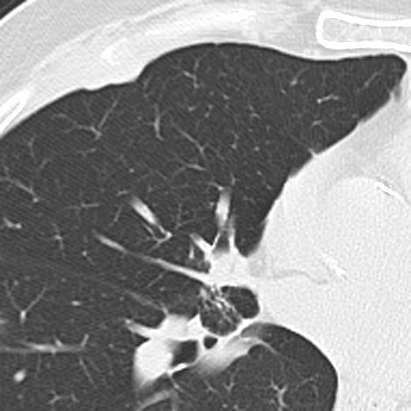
CT of the chest, five magnified axial slices from top to bottom, lung window.
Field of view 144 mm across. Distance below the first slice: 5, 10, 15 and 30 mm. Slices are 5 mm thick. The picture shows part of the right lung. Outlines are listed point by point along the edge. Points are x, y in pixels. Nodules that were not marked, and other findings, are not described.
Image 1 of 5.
A solid lung mass is seen in the right lung; it measures about 1.4 x 1.4 cm on this slice. Outline: 220,254 213,265 213,278 224,285 246,283 251,275 251,264 246,254 238,250 226,250.
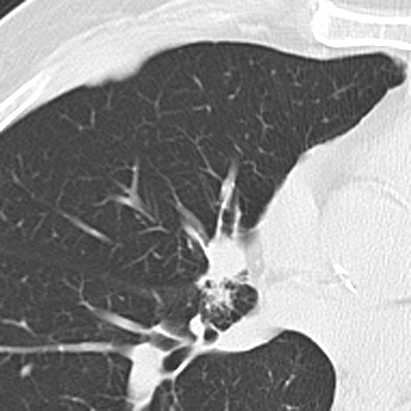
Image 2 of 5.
Solid lung mass in the right lung, about 1.9 x 1.6 cm. Its outline runs through 216,230 207,243 209,274 216,283 222,283 226,279 242,274 246,270 249,258 242,244 230,232.
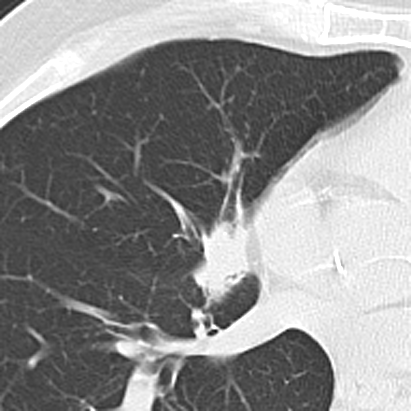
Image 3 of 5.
This slice shows a solid lung mass of about 2.9 x 1.8 cm in the right lung. Its edge follows 229,219 218,222 205,232 204,255 194,271 196,285 209,300 224,296 237,285 249,266 246,230.
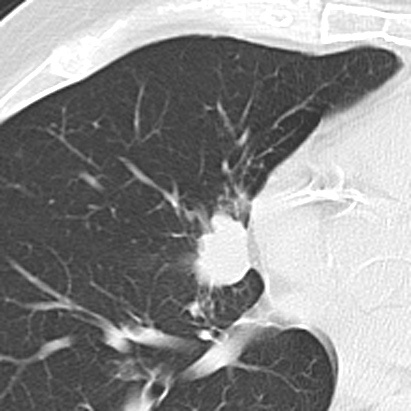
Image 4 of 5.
There is a solid lung mass in the right lung, measuring about 2.8 x 2.0 cm. It is dense throughout, with no ground-glass part. Its outline runs through 214,213 200,238 196,280 210,292 223,292 239,283 249,271 251,255 244,226 222,213.
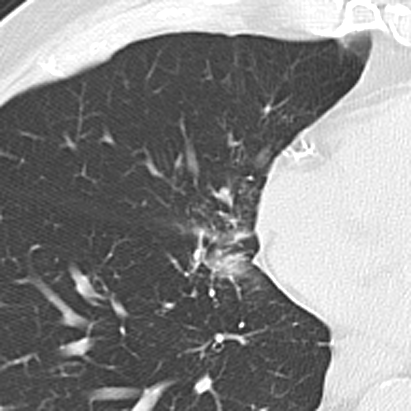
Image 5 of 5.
A solid lung mass is seen in the right lung; it measures about 1.4 x 1.0 cm on this slice. Its outline runs through 248,254 246,252 231,254 213,263 213,273 221,279 237,281 249,266.
Impression: Solid lung mass in the right lung, up to 2.9 cm on these images.